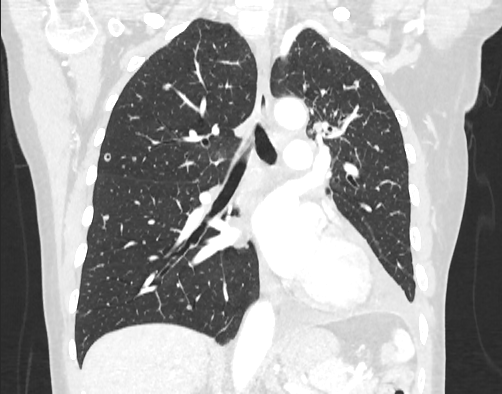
Chest CT with intravenous contrast, coronal reconstruction, lung window settings.
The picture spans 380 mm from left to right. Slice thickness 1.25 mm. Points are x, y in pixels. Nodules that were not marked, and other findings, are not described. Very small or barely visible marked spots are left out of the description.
At least six nodules are seen on this plane. (1) Nodule, 5 mm, in the right lung, at (107, 216). (2) Lesion, 7 mm, in the right mid zone, at (108, 156). (3) Nodule, 6 mm, in the upper zone of the right lung, at (167, 86). (4) 5 mm nodule in the right basal zone, at (189, 307). (5) Nodule, 4 mm, in the left upper lung, at (355, 82). (6) 5 mm nodule in the left lung, at (376, 147).